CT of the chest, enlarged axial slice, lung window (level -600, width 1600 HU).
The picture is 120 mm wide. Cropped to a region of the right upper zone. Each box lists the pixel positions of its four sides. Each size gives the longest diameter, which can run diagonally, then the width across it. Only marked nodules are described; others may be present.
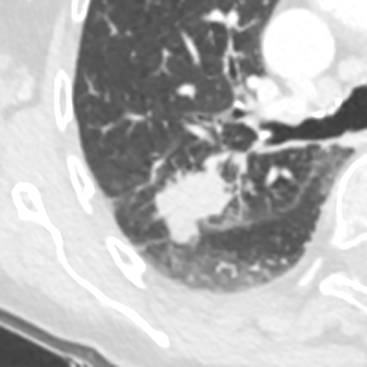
Description: A solid mass is seen in the right upper lung; it measures about 26 x 21 mm on this slice. It lies within left=156, top=171, right=232, bottom=241.